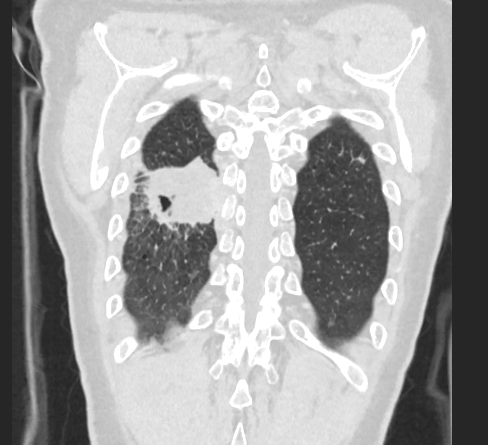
Chest CT, coronal reconstruction, lung window settings.
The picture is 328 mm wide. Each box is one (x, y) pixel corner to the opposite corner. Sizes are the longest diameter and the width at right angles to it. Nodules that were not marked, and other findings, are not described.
Description: Two lesions are seen on this plane. (1) Cavitating lung mass, 6.6 x 5.0 cm, in the right mid zone, within (126, 156) to (224, 228). (2) Nodule, 0.7 x 0.5 cm, in the left lung, within (357, 153) to (365, 163).
IMPRESSION: Two pulmonary lesions, one in each lung, the largest 6.6 cm on this plane.